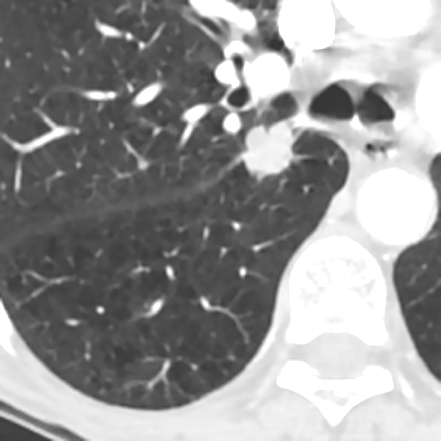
CT of the chest, series of five magnified axial images, cranial to caudal, lung window.
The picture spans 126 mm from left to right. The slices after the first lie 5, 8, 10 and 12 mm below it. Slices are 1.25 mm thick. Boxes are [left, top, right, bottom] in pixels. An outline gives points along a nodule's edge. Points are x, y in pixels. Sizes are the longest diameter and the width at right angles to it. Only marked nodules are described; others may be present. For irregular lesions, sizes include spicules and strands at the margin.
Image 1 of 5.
A solid nodule is seen in the lung; it measures about 17 x 15 mm on this slice. It lies within [242, 122, 294, 176].
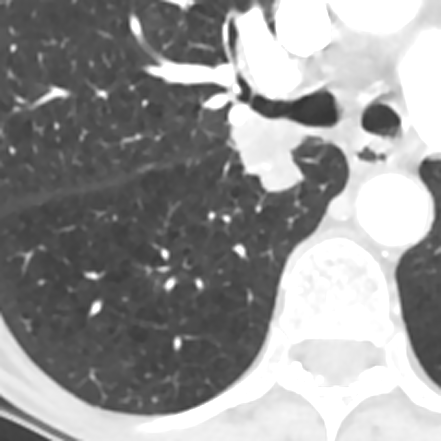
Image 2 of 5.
A solid nodule is seen in the lung; it measures about 26 x 22 mm on this slice. Position: [234, 109, 307, 193].
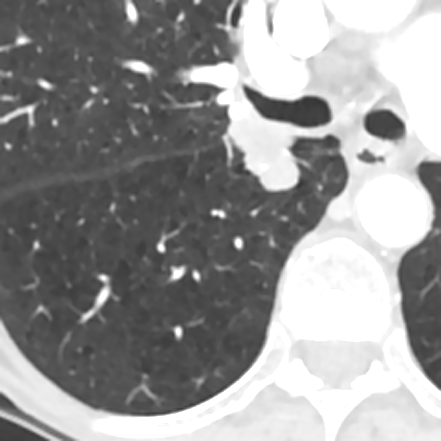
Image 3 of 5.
Solid nodule in the lung, about 25 x 18 mm. It is dense throughout, with no ground-glass part. Its bounding box is [229, 110, 298, 191].
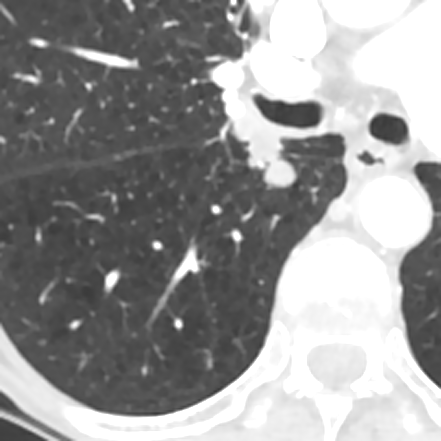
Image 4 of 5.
There is a solid nodule in the lung, measuring about 28 x 12 mm. Its edge follows 248,98 247,113 236,121 236,132 251,143 251,164 265,159 269,164 266,179 286,187 294,181 294,172 278,158 283,134.
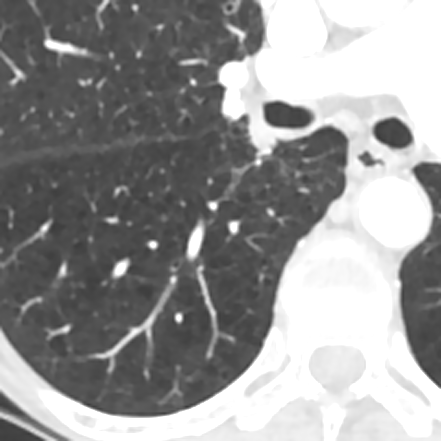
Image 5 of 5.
Solid nodule in the lung, about 14 x 8 mm. Its bounding box is [249, 111, 278, 156].
Impression: Solid nodule in the lung, up to 28 mm on these images.